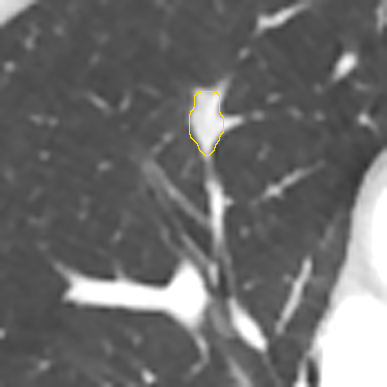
Thoracic CT, magnified axial slice, lung window settings.
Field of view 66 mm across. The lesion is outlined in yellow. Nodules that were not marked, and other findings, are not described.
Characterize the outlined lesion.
This slice shows a solid nodule of about 1.0 x 0.5 cm in the lung, surrounded by aerated lung.
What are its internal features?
It is dense throughout, with no ground-glass part.